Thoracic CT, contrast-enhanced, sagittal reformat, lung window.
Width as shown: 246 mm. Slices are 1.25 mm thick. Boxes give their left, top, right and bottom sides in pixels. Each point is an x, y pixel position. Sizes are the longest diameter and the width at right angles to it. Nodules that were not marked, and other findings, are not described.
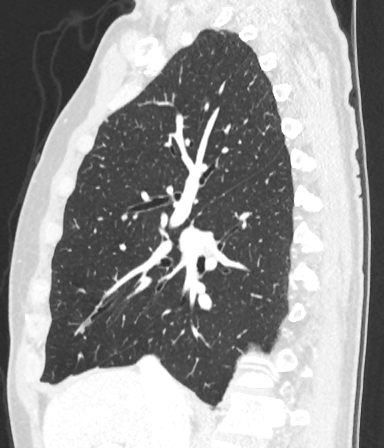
This plane shows two pulmonary nodules. (1) 3 mm nodule in the lower lung, anterior, at (88, 323). (2) Nodule, 5 mm, in the mid zone, anterior, within left=122, top=214, right=128, bottom=219.